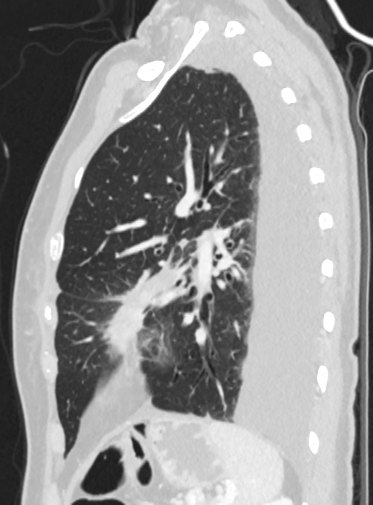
Thoracic CT with intravenous contrast, sagittal reconstruction, lung window (level -450, width 1500 HU).
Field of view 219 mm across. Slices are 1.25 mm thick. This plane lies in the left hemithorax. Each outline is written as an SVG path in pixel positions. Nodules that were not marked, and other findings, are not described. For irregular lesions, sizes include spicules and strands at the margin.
On this image: Solid lung mass in the left lung, about 5.2 x 3.3 cm. It is dense throughout, with no ground-glass part. Its outline runs through M172 283L143 282L138 288L126 290L124 295L110 297L118 308L104 333L109 335L113 349L138 350L137 331L144 323V309L159 291L172 287Z.
IMPRESSION: Left lung: solid lung mass, 5.2 cm. A lung mass over 3 cm is treated as cancer until proven otherwise and usually needs PET/CT and tissue sampling.